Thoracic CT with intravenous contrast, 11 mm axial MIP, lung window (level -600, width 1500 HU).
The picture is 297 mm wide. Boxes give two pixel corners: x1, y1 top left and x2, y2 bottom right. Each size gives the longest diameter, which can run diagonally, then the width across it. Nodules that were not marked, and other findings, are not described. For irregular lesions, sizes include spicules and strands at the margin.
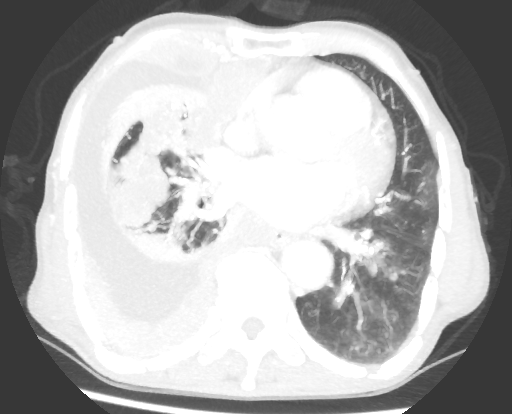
{"findings": "A solid lesion is seen in the right lower zone; it measures about 86 x 38 mm on this projection.", "position": "x1=111 y1=97 x2=188 y2=235.", "impression": "86 mm solid lesion in the lower zone of the right lung."}